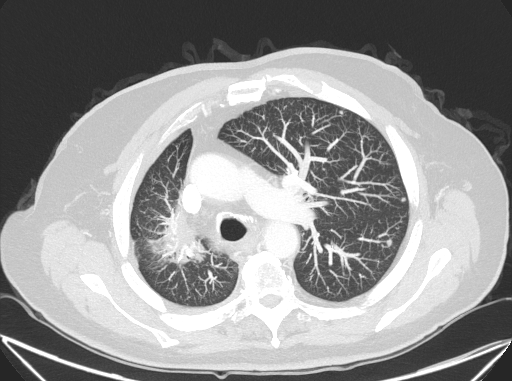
CT of the lungs, contrast-enhanced, 11 mm axial MIP, lung window (level -500, width 1500 HU).
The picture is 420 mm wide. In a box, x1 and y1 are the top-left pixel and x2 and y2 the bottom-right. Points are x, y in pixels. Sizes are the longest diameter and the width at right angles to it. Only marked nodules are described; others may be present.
On this image: This projection shows three pulmonary nodules. (1) 4 mm nodule in the upper zone of the left lung, anteriorly, at (341, 112). (2) 7 mm solid nodule in the left lung, within x1=386 y1=238 x2=393 y2=247. (3) 6 by 4 mm nodule in the left upper zone, within x1=400 y1=198 x2=406 y2=202.
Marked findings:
Three pulmonary nodules in the left lung, the largest 7 mm on this projection.